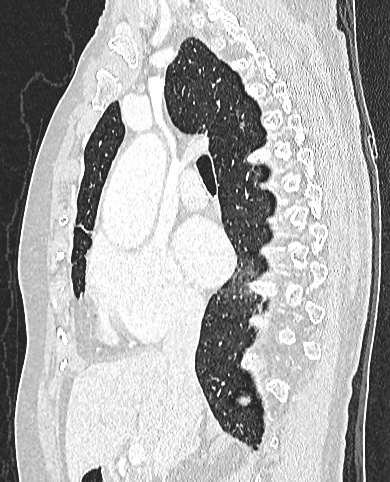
CT of the lungs, sagittal reformatted image, lung window (level -500, width 1500 HU).
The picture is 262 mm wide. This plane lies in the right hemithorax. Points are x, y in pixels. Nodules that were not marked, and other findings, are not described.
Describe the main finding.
Pulmonary nodule in the right upper zone, about 4 mm.
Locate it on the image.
It lies at (242, 124).